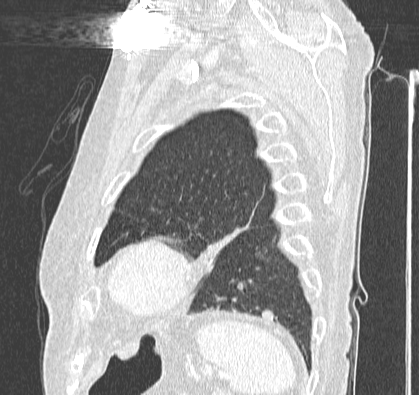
Chest CT, contrast-enhanced, sagittal reconstruction, lung window (level -600, width 1600 HU).
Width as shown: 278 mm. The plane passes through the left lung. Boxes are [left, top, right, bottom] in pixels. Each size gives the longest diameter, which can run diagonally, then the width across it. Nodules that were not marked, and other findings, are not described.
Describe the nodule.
A solid nodule is seen in the left basal lung; it measures about 10 x 9 mm on this plane.
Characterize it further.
It is dense throughout, with no ground-glass part.
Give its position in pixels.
Location on the image: [263, 309, 273, 322].